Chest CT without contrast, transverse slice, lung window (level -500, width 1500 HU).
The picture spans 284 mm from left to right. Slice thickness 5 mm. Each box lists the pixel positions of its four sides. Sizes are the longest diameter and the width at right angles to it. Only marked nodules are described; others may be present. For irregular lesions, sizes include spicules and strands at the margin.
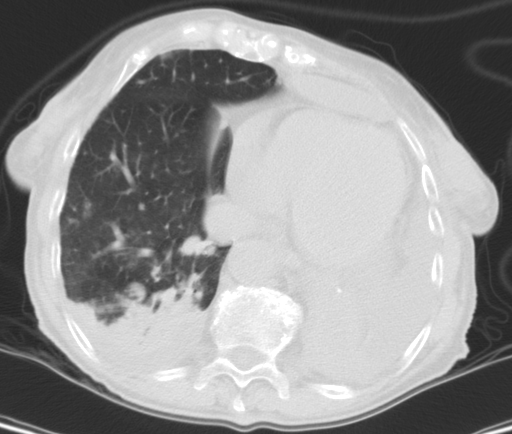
Findings: At least five lesions are seen on this slice. (1) Nodule, 12 by 6 mm, in the right lung, within left=81, top=199, right=92, bottom=220. (2) Nodule, 6 by 4 mm, in the right lung, surrounded by aerated lung, within left=138, top=203, right=145, bottom=211. (3) 75 by 60 mm group of merging nodules or irregular mass in the right lung, posterior, within left=69, top=273, right=203, bottom=373. (4) Nodule, 11 by 6 mm, in the right lung, posteriorly, away from the chest wall, within left=151, top=265, right=161, bottom=284. (5) 8 by 4 mm nodule, posteriorly, within left=205, top=245, right=216, bottom=255.
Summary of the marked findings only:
Multiple pulmonary lesions, up to 75 mm here.